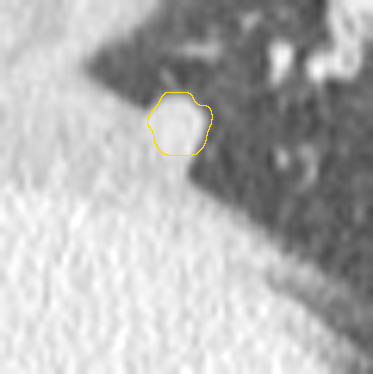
CT of the chest, enlarged sagittal reconstruction, lung window (level -600, width 1600 HU).
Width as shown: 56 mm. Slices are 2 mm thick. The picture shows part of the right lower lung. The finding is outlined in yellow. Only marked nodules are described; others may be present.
On this image: Round solid nodule in the right lower zone, about 1.0 x 0.9 cm.